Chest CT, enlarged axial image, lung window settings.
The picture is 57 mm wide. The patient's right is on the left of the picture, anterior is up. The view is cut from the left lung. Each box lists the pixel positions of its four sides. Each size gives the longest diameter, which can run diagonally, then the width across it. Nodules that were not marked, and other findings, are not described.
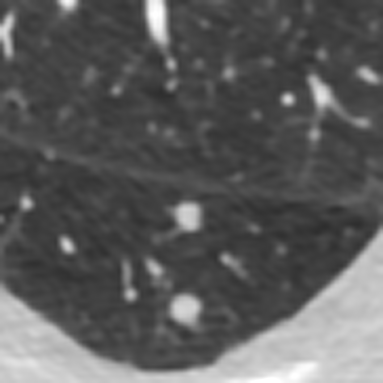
Lung nodule in the left lung, about 4 mm. It lies within left=178, top=206, right=201, bottom=230.